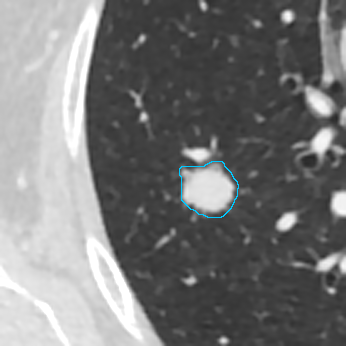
Thoracic CT, transverse slice, magnified, lung window (level -500, width 1500 HU).
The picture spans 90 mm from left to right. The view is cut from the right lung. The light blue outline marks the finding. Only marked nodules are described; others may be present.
There is a solid nodule in the right lung, measuring about 16 by 14 mm.